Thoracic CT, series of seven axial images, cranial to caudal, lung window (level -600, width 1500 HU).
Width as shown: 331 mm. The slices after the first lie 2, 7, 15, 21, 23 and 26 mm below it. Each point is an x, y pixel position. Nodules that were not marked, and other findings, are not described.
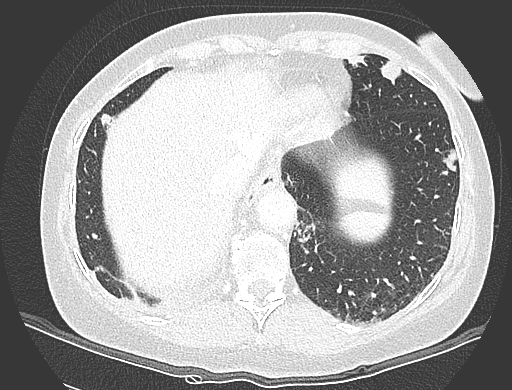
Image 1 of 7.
This slice shows four pulmonary nodules. (1) 8 mm lung nodule in the lower zone of the right lung, anteriorly, at (106, 120). (2) 11 x 5 mm lung nodule in the left lower lung, anteriorly, at (356, 60). (3) Lung nodule, 14 x 12 mm, in the left lower zone, anterior, against the costal pleura, at (391, 70). (4) 11 x 7 mm lung nodule in the left lower lung, at (452, 158).
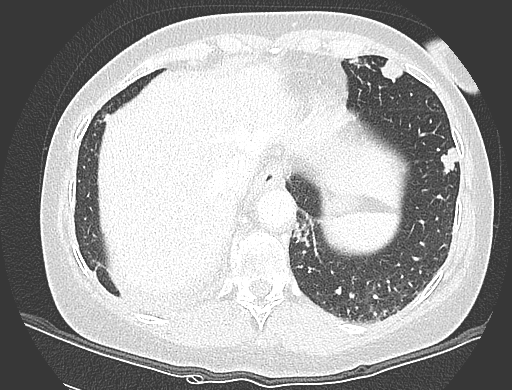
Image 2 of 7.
There are three pulmonary nodules on this slice. (1) 6 x 3 mm lung nodule in the right lower lung, anteriorly, at (108, 115). (2) 16 x 14 mm lung nodule in the left lower lung, anterior, against the costal pleura, at (391, 71). (3) Lung nodule, 16 x 12 mm, in the left lower lung, abutting the pleura, at (449, 161).
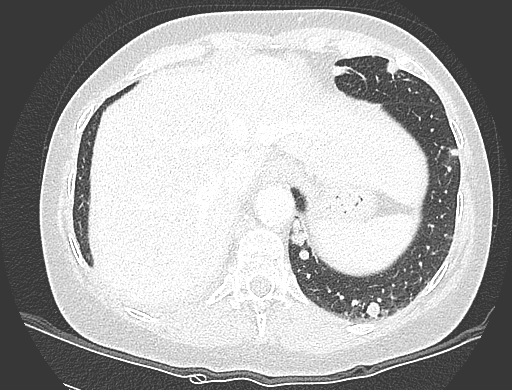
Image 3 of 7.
There are five pulmonary nodules on this slice. (1) Lung nodule, 18 x 11 mm, in the left lower zone, at (299, 237). (2) 8 mm lung nodule in the lower zone of the left lung, posterior, at (305, 255). (3) 10 x 9 mm lung nodule in the left lower lung, posteriorly, abutting the pleura, at (374, 309). (4) 8 mm lung nodule in the left lower zone, anteriorly, at (392, 67). (5) Lung nodule, 5 mm, in the lower zone of the left lung, at (455, 152).
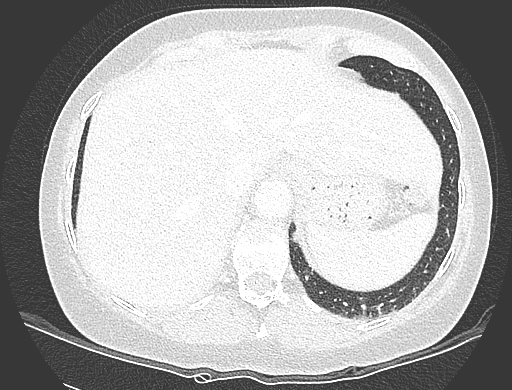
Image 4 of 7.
There is a lung nodule in the left lower lung, measuring about 8 x 4 mm. It lies at (294, 235).
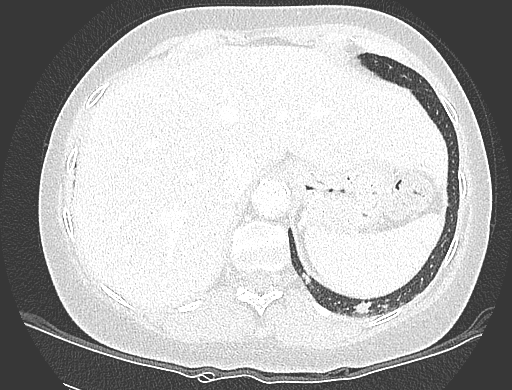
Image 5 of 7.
This slice shows two pulmonary nodules. (1) Lung nodule, 8 x 5 mm, in the left lower zone, posteriorly, at (308, 280). (2) 12 x 9 mm lung nodule in the left lower zone, posteriorly, at (362, 308).
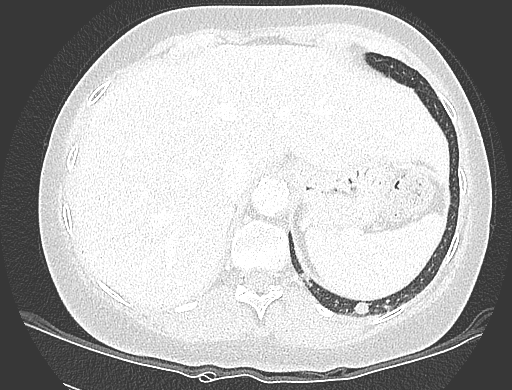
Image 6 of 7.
This slice shows two pulmonary nodules. (1) 12 x 5 mm lung nodule in the left lower zone, posteriorly, at (306, 279). (2) Lung nodule, 10 x 9 mm, in the left lower lung, posteriorly, at (362, 308).
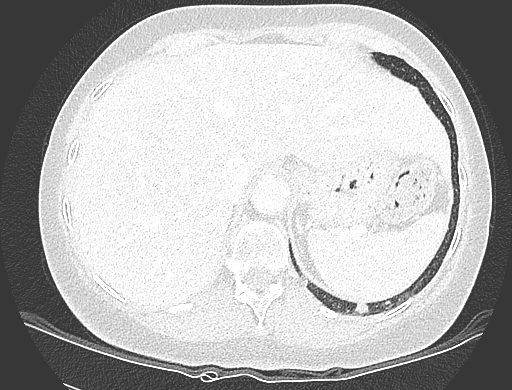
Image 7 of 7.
There are three pulmonary nodules on this slice. (1) 8 x 4 mm lung nodule in the lower zone of the left lung, posterior, at (305, 281). (2) 8 mm lung nodule in the lower zone of the left lung, posterior, at (362, 307). (3) 4 mm lung nodule in the lower zone of the left lung, posterior, at (387, 303).
IMPRESSION: Multiple pulmonary nodules in both lungs.